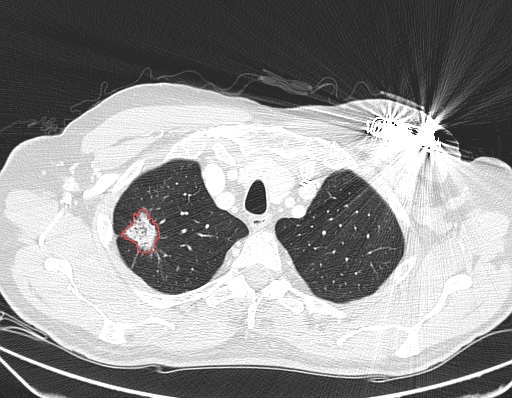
CT of the chest with intravenous contrast, axial image, lung window (level -550, width 1400 HU).
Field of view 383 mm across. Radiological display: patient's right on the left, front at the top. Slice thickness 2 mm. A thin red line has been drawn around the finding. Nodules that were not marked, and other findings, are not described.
{"findings": "This slice shows a solid mass of about 32 by 27 mm in the right upper lobe."}